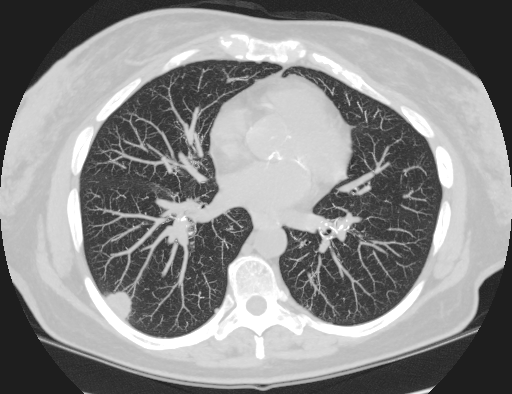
Thoracic CT, non-contrast, axial MIP over 9 mm, lung window settings.
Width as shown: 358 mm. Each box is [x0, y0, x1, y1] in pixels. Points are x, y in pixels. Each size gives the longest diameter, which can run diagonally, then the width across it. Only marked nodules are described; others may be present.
Description: This projection shows two pulmonary nodules. (1) 26 x 16 mm solid nodule in the right lung, posterior, within [104, 291, 133, 320]. (2) Nodule, 5 x 3 mm, in the right lung, posteriorly, at (216, 310).
Summary: Multiple pulmonary nodules in the right lung, up to 26 mm here.